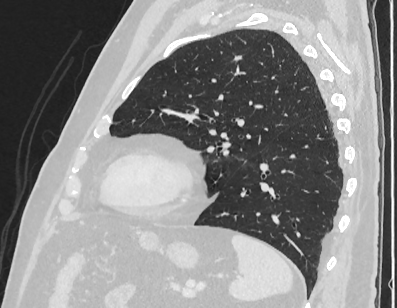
Chest CT with intravenous contrast, sagittal reconstruction, lung window (level -450, width 1500 HU).
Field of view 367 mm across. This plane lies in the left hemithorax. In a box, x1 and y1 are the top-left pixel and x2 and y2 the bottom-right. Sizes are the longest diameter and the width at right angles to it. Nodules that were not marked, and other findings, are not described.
A solid lung nodule is seen in the left upper lobe; it measures about 8 x 5 mm on this plane. It is of uniform soft-tissue density and hides the vessels within it. It lies within x1=235 y1=55 x2=242 y2=60.